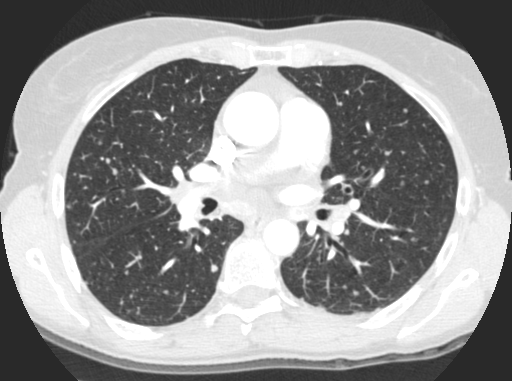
Chest CT, contrast-enhanced, axial slice, lung window (level -550, width 1400 HU).
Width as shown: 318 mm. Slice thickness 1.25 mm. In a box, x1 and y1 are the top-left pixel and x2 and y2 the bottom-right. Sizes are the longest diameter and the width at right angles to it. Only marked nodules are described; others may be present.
There is a nodule in the right mid lung, posteriorly, measuring about 5 mm. Its bounding box is x1=211 y1=265 x2=218 y2=272.